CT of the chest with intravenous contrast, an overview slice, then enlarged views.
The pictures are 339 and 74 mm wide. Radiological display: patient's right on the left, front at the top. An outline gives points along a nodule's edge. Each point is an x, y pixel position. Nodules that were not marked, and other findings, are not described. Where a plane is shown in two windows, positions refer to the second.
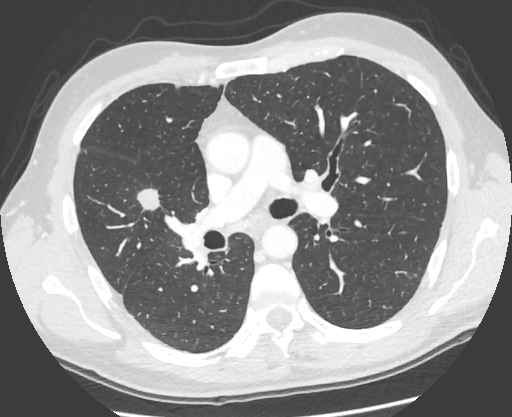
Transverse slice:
A solid nodule is seen in the mid zone of the right lung, away from the chest wall; it measures about 1.7 x 1.7 cm on this slice. Outline: 139,193 137,195 137,200 143,209 153,211 158,209 158,189 149,189.
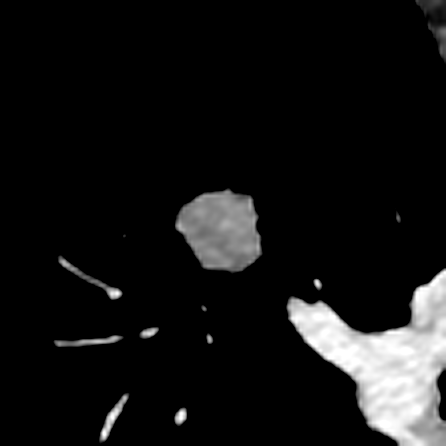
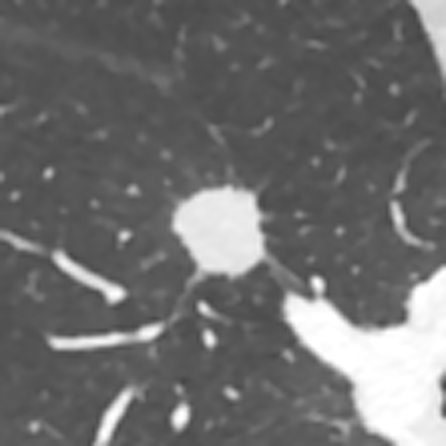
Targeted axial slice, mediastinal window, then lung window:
There is a solid nodule in the mid zone of the right lung, away from the chest wall, measuring about 1.7 x 1.7 cm. It is of soft-tissue attenuation, about 40 HU. Outline: 183,205 173,215 173,234 199,272 242,280 260,270 264,235 256,221 258,189 223,189.
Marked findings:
Solid nodule in the right mid zone, up to 1.7 cm on these images.